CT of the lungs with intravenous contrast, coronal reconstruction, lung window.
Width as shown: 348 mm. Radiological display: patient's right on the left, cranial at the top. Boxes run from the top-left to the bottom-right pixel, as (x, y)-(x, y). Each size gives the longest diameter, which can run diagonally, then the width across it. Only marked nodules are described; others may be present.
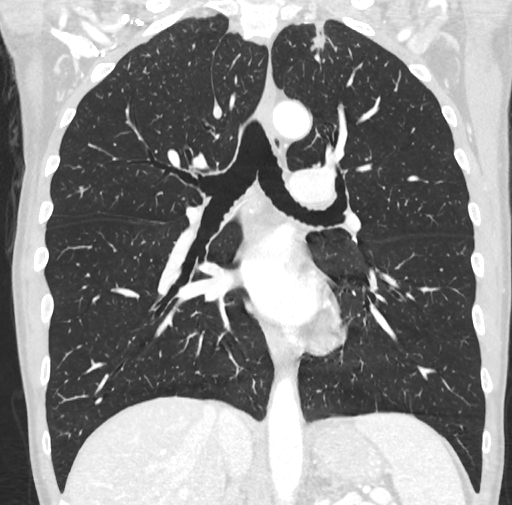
- Findings: There is a lobulated or irregular solid nodule in the left upper lobe, measuring about 1.8 x 1.0 cm.
- Position: (313, 24)-(325, 48).
- Impression: Left upper lobe: solid nodule, 1.8 cm.